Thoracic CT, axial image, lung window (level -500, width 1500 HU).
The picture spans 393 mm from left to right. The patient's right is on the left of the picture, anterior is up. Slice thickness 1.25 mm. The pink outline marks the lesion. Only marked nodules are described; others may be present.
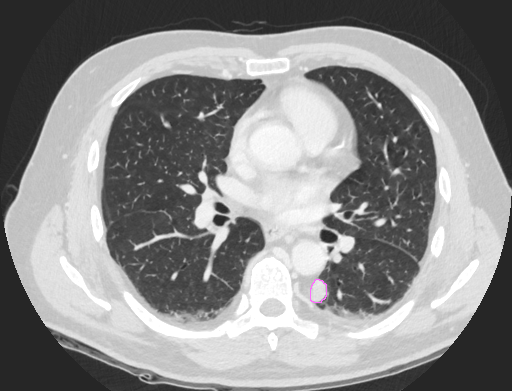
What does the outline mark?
There is a solid nodule in the left mid lung, posterior, against the mediastinum or hilum, measuring about 17 by 12 mm.